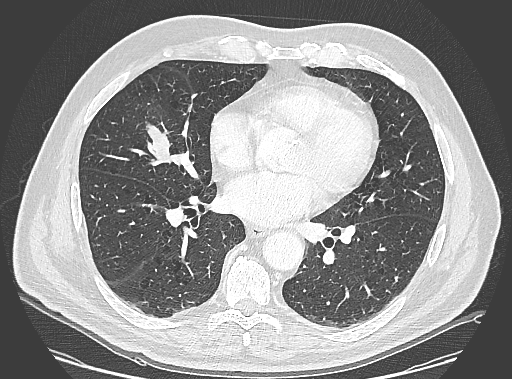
CT of the lungs with intravenous contrast, axial slice, lung window.
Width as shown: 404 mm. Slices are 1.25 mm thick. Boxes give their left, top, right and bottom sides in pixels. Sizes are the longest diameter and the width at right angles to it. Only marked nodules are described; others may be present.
- Findings: There is a solid mass in the right lung, measuring about 3.9 x 1.7 cm.
- Position: left=145, top=121, right=172, bottom=163.